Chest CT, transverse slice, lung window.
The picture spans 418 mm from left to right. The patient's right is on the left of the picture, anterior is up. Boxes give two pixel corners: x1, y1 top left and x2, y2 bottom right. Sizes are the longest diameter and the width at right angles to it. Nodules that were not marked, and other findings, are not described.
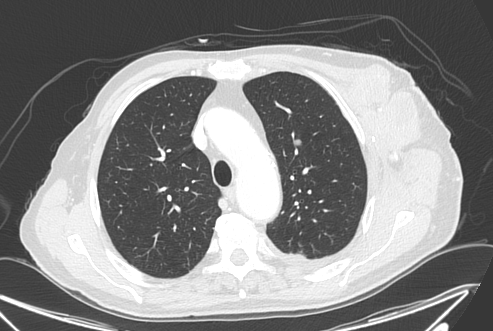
FINDINGS: Solid nodule in the left upper zone, about 0.7 x 0.6 cm. Its bounding box is x1=294 y1=140 x2=302 y2=146.